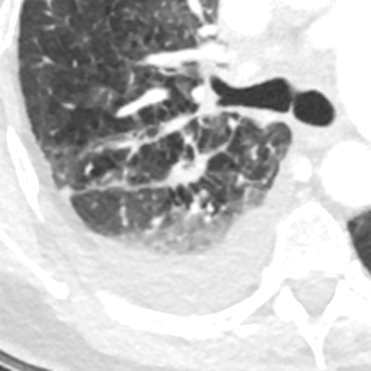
Thoracic CT, enlarged axial slice, lung window.
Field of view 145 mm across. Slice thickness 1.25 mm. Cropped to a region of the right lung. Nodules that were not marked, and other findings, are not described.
Description: Solid lesion in the right lung, about 20 by 10 mm.